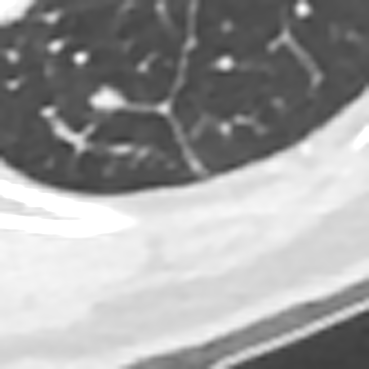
CT of the lungs, magnified axial image, lung window (level -600, width 1500 HU).
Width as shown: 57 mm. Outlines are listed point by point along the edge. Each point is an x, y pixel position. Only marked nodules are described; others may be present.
Description: There is a nodule in the lung, measuring about 6 mm. Outline: 100,85 89,100 91,110 110,115 130,100 113,85.